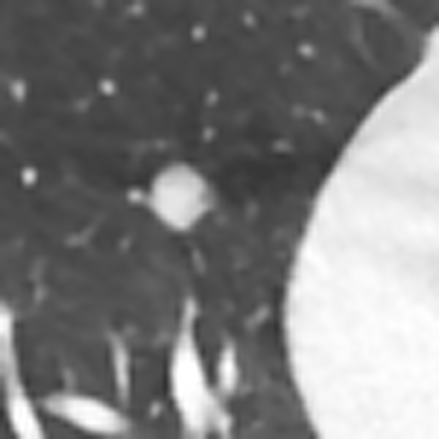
Chest CT, enlarged axial slice, lung window settings.
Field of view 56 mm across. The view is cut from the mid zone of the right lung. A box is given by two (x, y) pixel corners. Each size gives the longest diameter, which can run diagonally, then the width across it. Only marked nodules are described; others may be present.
Findings: A solid pulmonary nodule is seen in the right mid zone; it measures about 9 mm on this slice. Its bounding box is (152, 164)-(210, 231).